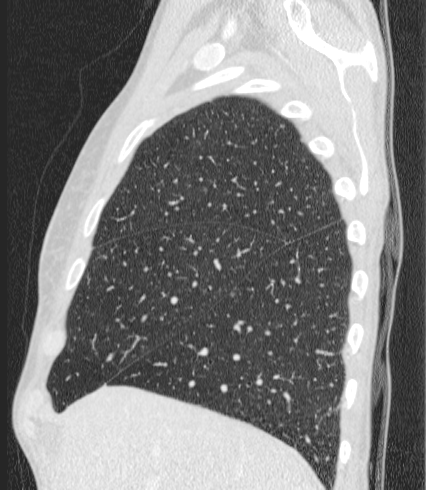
Thoracic CT, contrast-enhanced, sagittal reformat, lung window (level -500, width 1500 HU).
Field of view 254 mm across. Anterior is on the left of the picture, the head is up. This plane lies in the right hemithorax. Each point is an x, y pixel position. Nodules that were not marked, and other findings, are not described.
- Findings: There is a nodule in the right upper lung, measuring about 0.3 x 0.2 cm.
- Position: (282, 125).
- Impression: Right upper lung: nodule, 0.3 cm in average diameter.